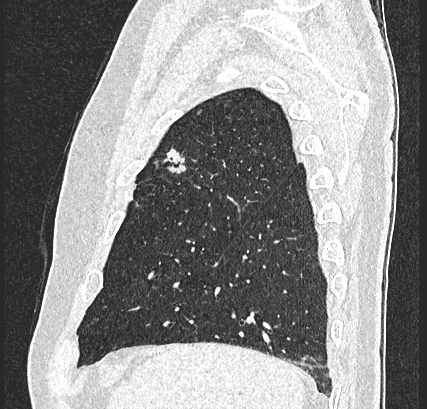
Thoracic CT, sagittal reformatted image, lung window (level -550, width 1400 HU).
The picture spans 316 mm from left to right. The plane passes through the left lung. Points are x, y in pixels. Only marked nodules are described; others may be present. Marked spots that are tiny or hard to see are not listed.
{"findings": "This plane shows a solid pulmonary nodule of about 15 by 10 mm in the left lung.", "position": "It lies at (173, 156)."}